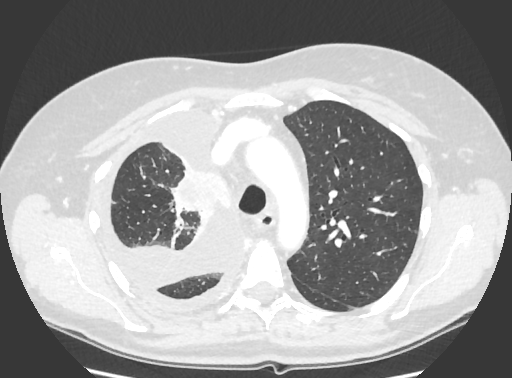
Thoracic CT, transverse slice, lung window (level -600, width 1500 HU).
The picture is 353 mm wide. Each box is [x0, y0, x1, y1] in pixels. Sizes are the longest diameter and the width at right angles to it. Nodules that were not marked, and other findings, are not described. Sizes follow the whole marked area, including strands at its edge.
This slice shows an irregularly shaped solid mass of about 53 by 39 mm in the right upper lobe, against the mediastinum or hilum. Position: [171, 161, 229, 236].